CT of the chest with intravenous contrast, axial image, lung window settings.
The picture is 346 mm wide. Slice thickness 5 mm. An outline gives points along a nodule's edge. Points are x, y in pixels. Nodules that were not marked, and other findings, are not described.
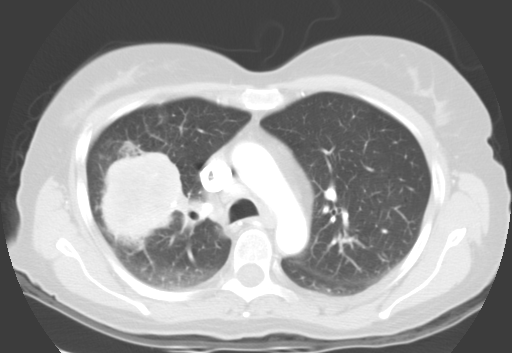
- Findings: Solid mass in the right upper zone, about 75 x 60 mm.
- Position: Its edge follows 126,142 120,150 123,156 104,176 100,210 116,242 141,251 158,229 170,227 173,212 185,207 187,197 177,168 165,155.